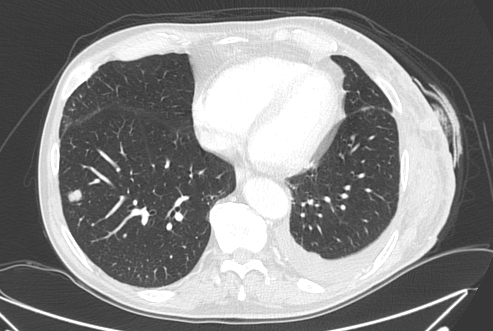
CT of the lungs, axial slice, lung window settings.
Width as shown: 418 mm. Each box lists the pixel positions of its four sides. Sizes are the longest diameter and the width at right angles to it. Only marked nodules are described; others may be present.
FINDINGS: There is a solid nodule in the right lung, measuring about 13 by 11 mm. Location on the image: left=69, top=189, right=81, bottom=202.